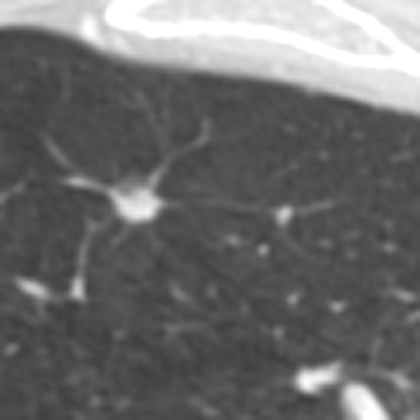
CT of the chest, axial image, magnified, lung window.
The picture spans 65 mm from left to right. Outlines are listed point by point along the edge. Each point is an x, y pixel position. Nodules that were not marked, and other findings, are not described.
Lung nodule in the lung, surrounded by aerated lung, about 0.8 x 0.7 cm. Its edge follows 127,186 114,200 119,215 129,225 153,225 163,199 142,184.